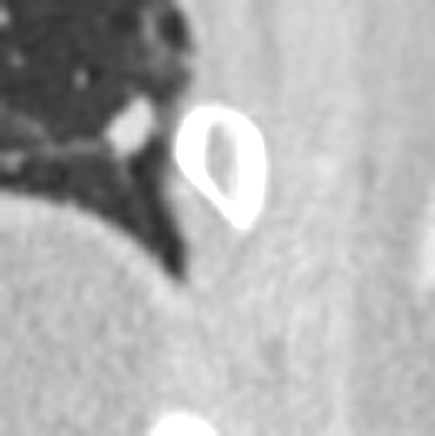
CT of the lungs, coronal reformat, magnified, lung window (level -450, width 1500 HU).
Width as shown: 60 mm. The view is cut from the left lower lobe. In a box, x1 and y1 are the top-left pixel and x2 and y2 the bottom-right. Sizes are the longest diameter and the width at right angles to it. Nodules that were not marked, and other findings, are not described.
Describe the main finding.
Ovoid solid pulmonary nodule in the left lower lobe, about 9 by 5 mm.
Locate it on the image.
It lies within x1=114 y1=95 x2=159 y2=152.